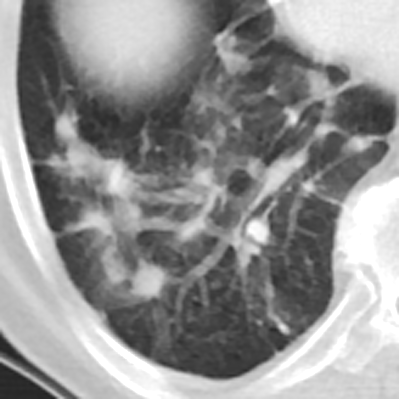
Thoracic CT, series of five enlarged axial images, cranial to caudal, lung window (level -450, width 1500 HU).
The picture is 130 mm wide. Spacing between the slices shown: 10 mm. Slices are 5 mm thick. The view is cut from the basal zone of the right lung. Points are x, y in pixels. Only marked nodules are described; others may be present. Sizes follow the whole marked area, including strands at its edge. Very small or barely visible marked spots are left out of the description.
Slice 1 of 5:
This slice shows at least six lesions. (1) 4.8 x 3.0 cm group of merging nodules or irregular mass in the right lung, at (86, 164). (2) Cluster of touching nodules or irregular nodule, 2.4 x 1.7 cm, in the basal zone of the right lung, at (150, 280). (3) 2.6 x 1.1 cm irregular nodule or cluster of touching nodules in the basal zone of the right lung, at (205, 180). (4) Cluster of touching nodules or irregular nodule, 1.6 x 1.1 cm, in the right lung, surrounded by aerated lung, at (239, 65). (5) 0.5 x 0.4 cm pulmonary nodule in the right lung, surrounded by aerated lung, at (237, 122). (6) Pulmonary nodule, 1.1 x 0.7 cm, in the right lung, at (320, 85).
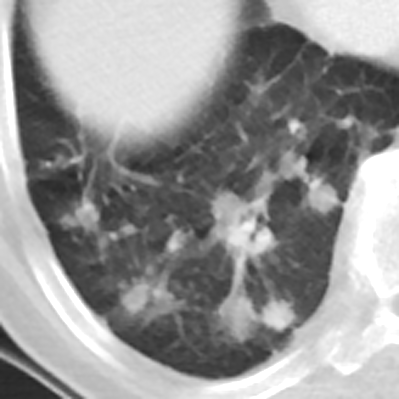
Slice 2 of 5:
At least six lesions are seen on this slice. (1) 0.5 x 0.4 cm pulmonary nodule in the right lung, at (102, 241). (2) Pulmonary nodule, 0.5 x 0.4 cm, in the right lung, away from the chest wall, at (126, 230). (3) Solid pulmonary nodule, 1.9 x 1.0 cm, in the right basal zone, at (163, 303). (4) 4.0 x 1.4 cm irregular mass or group of merging nodules in the right basal zone, at (229, 209). (5) Irregular nodule or cluster of touching nodules, 2.4 x 1.6 cm, in the basal zone of the right lung, at (243, 319). (6) 1.3 x 1.2 cm solid pulmonary nodule in the basal zone of the right lung, at (322, 201).
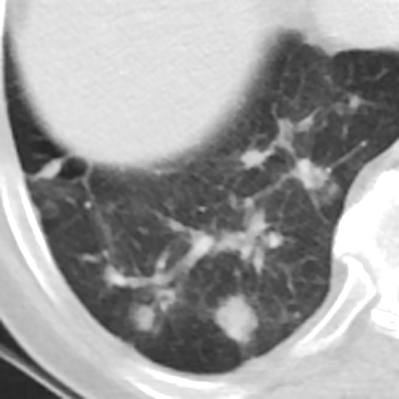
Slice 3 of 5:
At least five nodules are seen on this slice. (1) 2.1 x 1.1 cm cluster of touching nodules or irregular nodule in the right basal lung, at (146, 313). (2) 1.9 x 1.6 cm solid pulmonary nodule in the right basal lung, at (236, 319). (3) 2.2 x 1.6 cm irregular nodule or cluster of touching nodules in the right basal zone, at (245, 243). (4) 2.7 x 1.2 cm irregular nodule or cluster of touching nodules in the right basal lung, at (288, 130). (5) Solid pulmonary nodule, 1.7 x 0.9 cm, in the basal zone of the right lung, at (309, 176).
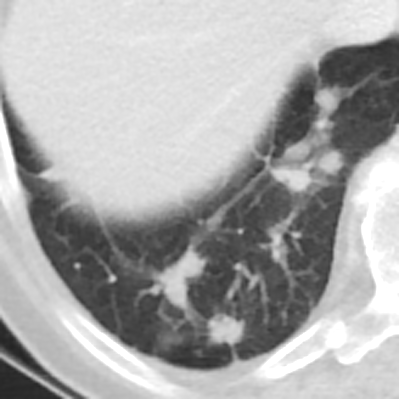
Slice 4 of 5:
This slice shows at least four lesions. (1) Solid pulmonary nodule, 2.1 x 1.4 cm, in the right basal lung, at (174, 285). (2) 1.5 x 1.3 cm solid pulmonary nodule in the basal zone of the right lung, at (226, 330). (3) Pulmonary nodule, 1.2 x 0.7 cm, in the right lung, away from the chest wall, at (279, 246). (4) Group of merging nodules or irregular mass, 3.8 x 2.1 cm, in the right basal zone, at (314, 156).
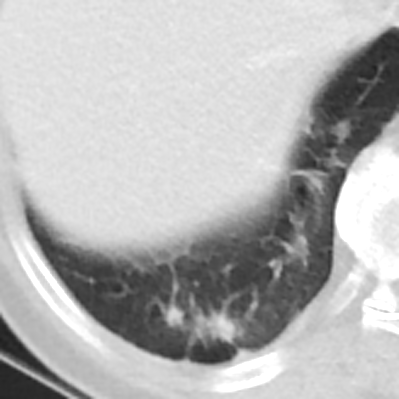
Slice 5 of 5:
This slice shows two pulmonary nodules. (1) Solid pulmonary nodule, 1.5 x 0.9 cm, in the basal zone of the right lung, at (216, 326). (2) 0.9 x 0.6 cm pulmonary nodule in the right lung, at (299, 252).
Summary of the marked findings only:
These slices show multiple lesions in the right lung.